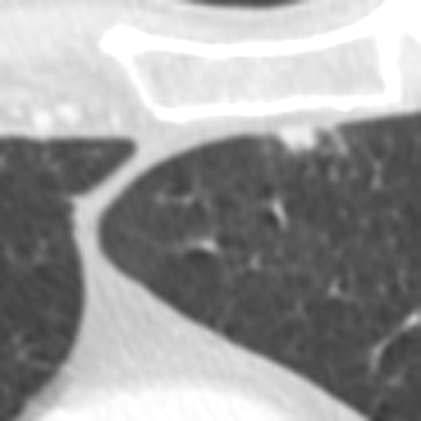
Chest CT, three enlarged axial slices from top to bottom, lung window.
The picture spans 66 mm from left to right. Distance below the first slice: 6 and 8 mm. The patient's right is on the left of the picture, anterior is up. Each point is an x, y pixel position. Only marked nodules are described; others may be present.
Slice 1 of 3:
Solid lung nodule, about 0.6 x 0.4 cm. It lies at (301, 139).
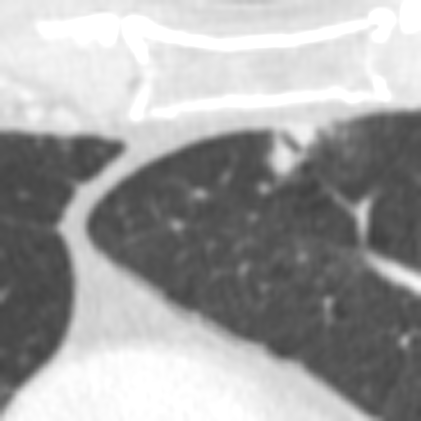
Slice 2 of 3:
About 1.0 x 0.5 cm here.
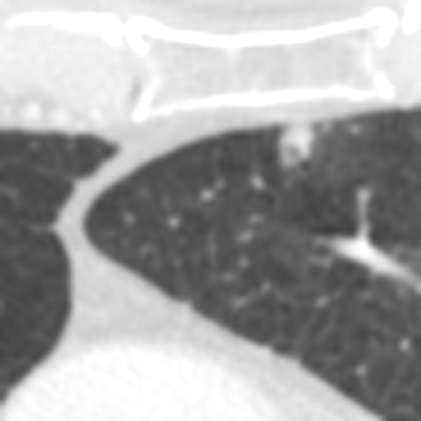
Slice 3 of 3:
At this level it is about 0.7 x 0.5 cm. It lies at (299, 140).
Conclusion: Solid lung nodule, up to 1.0 cm on these images.